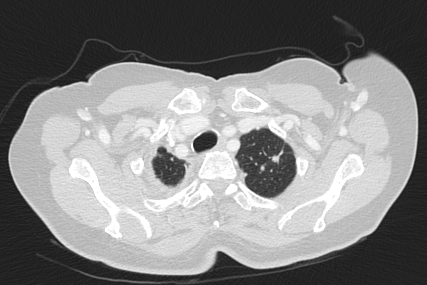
CT of the lungs, contrast-enhanced, axial image, lung window.
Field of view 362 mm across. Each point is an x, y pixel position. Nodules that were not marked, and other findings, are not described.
{"findings": "There are three pulmonary nodules on this slice. (1) 0.3 x 0.2 cm pulmonary nodule in the left apical lung, at (245, 175). (2) Pulmonary nodule, 0.5 x 0.3 cm, in the left apical lung, away from the chest wall, at (262, 168). (3) 0.6 x 0.5 cm pulmonary nodule in the left apical zone, at (276, 159)."}